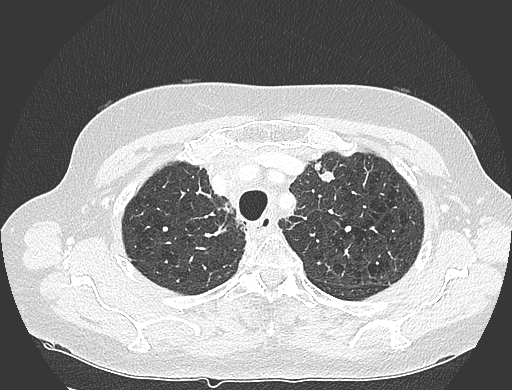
Thoracic CT, contrast-enhanced, transverse slice, lung window settings.
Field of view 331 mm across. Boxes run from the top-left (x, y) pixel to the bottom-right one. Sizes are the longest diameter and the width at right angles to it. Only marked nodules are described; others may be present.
{"findings": "Three nodules are seen on this slice. (1) 0.4 x 0.4 cm nodule in the upper zone of the right lung, within (163, 227) to (169, 232). (2) 0.5 x 0.5 cm nodule in the upper zone of the left lung, anteriorly, close to the pleura, within (315, 164) to (321, 170). (3) 1.1 x 0.7 cm nodule in the left upper zone, anterior, subpleural, within (319, 172) to (334, 182).", "impression": "Three pulmonary nodules in both lungs, the largest 1.1 cm on this slice."}